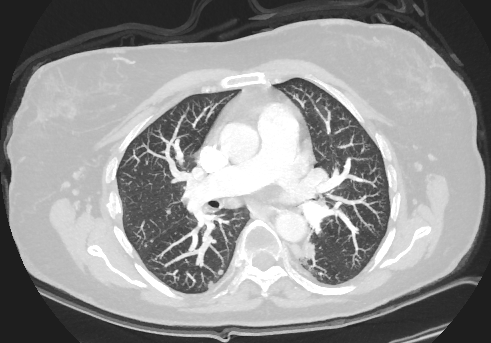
Thoracic CT with intravenous contrast, 9 mm axial MIP, lung window (level -450, width 1500 HU).
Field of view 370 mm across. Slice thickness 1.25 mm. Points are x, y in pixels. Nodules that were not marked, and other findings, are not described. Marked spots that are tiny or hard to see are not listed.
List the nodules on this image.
At least two nodules are seen on this projection. (1) Nodule, 4 mm, in the mid zone of the right lung, at (168, 212). (2) 22 x 14 mm solid nodule in the left mid zone, posteriorly, at (308, 252).